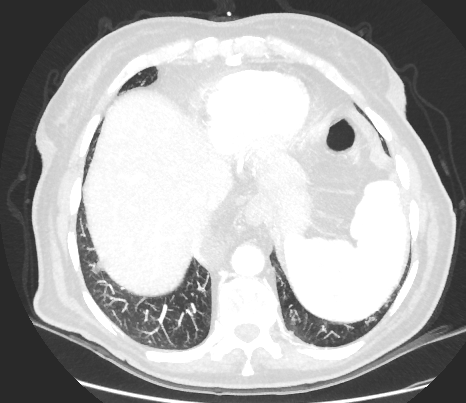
CT of the chest, contrast-enhanced, 9 mm axial MIP, lung window.
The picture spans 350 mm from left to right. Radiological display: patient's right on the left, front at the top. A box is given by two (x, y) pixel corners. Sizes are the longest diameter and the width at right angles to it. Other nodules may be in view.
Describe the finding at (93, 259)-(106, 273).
Solid lung nodule in the right lower lobe, about 12 by 10 mm.